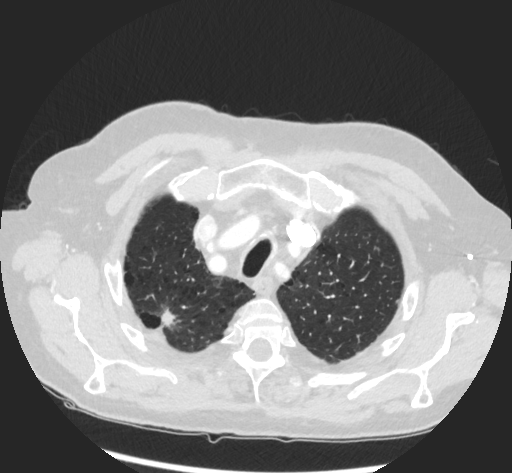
CT of the chest with intravenous contrast, series of four axial images, cranial to caudal, lung window (level -500, width 1500 HU).
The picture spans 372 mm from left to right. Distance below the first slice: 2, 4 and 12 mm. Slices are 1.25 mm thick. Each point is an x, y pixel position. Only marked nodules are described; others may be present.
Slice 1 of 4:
This slice shows a solid lung nodule of about 1.0 x 0.8 cm in the right upper lobe, posteriorly. Position: (167, 317).
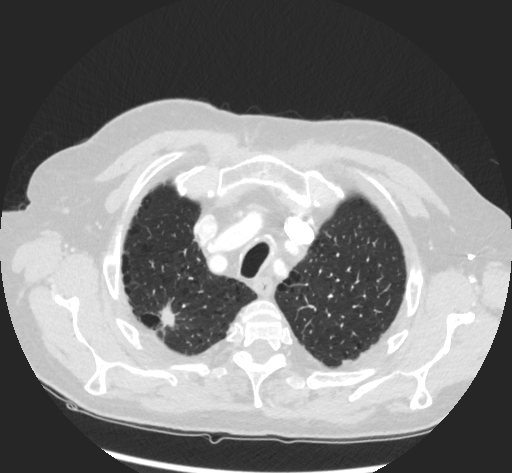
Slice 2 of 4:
It measures about 1.4 x 0.9 cm on this slice. It lies at (168, 318).
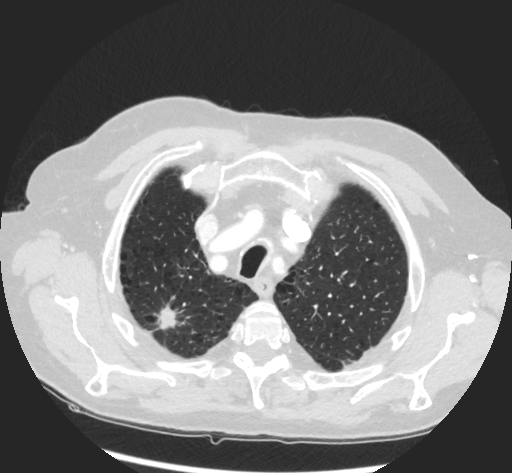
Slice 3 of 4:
It measures about 1.5 x 1.2 cm on this slice. It is dense throughout, with no ground-glass part. It lies at (167, 317).
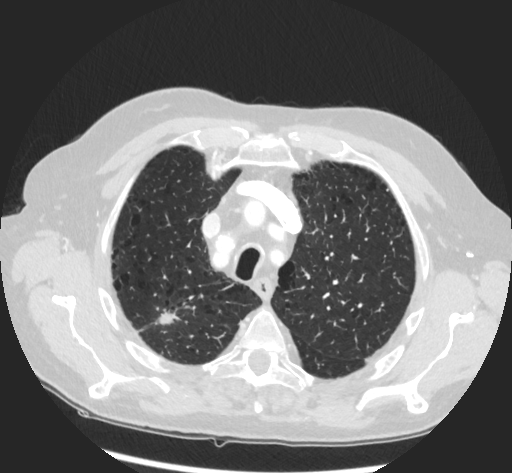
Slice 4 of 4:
It measures about 1.2 x 0.7 cm on this slice. Location on the image: (166, 318).
Impression: Solid lung nodule in the right upper lobe, up to 1.5 cm on these images.